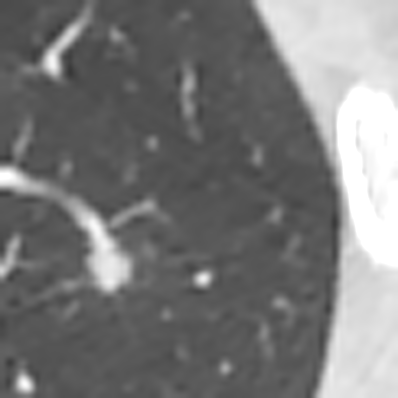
Chest CT, series of four magnified axial images, cranial to caudal, lung window (level -600, width 1600 HU).
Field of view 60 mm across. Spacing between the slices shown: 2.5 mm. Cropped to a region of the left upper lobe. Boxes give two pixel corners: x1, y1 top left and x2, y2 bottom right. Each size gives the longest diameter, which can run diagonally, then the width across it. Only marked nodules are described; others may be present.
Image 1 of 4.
Solid pulmonary nodule in the left upper lobe, about 8 by 6 mm. Location on the image: x1=87 y1=248 x2=136 y2=286.
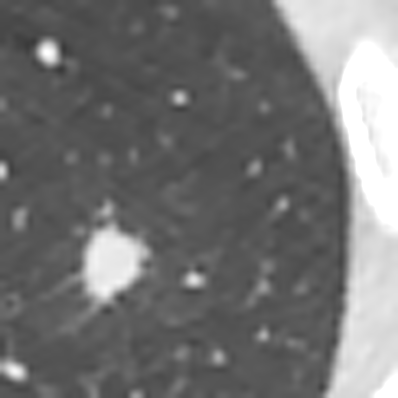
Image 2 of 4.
Solid pulmonary nodule in the left upper lobe, away from the chest wall, about 11 by 9 mm. It lies within x1=85 y1=231 x2=143 y2=305.
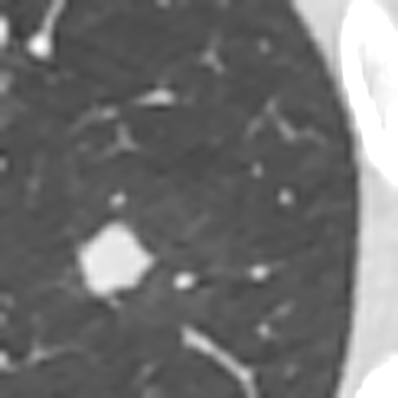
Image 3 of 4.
Solid pulmonary nodule in the left upper lobe, surrounded by aerated lung, about 11 by 10 mm. Location on the image: x1=85 y1=228 x2=155 y2=293.
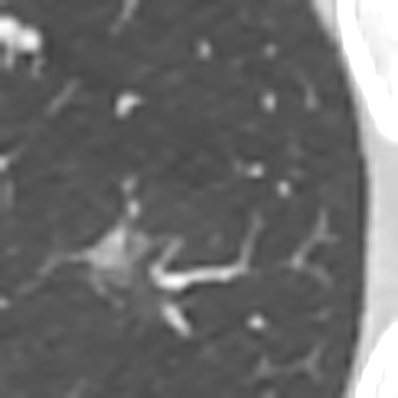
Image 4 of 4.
Solid pulmonary nodule in the left upper lobe, about 7 by 5 mm. It lies within x1=98 y1=229 x2=129 y2=273.
Impression: Solid pulmonary nodule in the left upper lobe, up to 11 mm on these images.